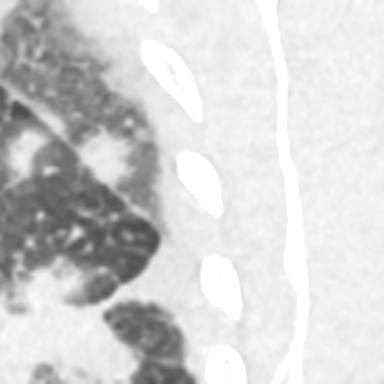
CT of the chest, coronal reformatted image, magnified, lung window.
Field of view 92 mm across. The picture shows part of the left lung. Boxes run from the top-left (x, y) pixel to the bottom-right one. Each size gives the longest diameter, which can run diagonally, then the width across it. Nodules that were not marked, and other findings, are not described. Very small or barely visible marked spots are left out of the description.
At least two nodules are seen on this plane. (1) 14 x 8 mm cluster of touching nodules or irregular nodule in the left lung, within (4, 129) to (48, 182). (2) Lesion, 13 x 12 mm, in the left lung, within (78, 138) to (129, 183).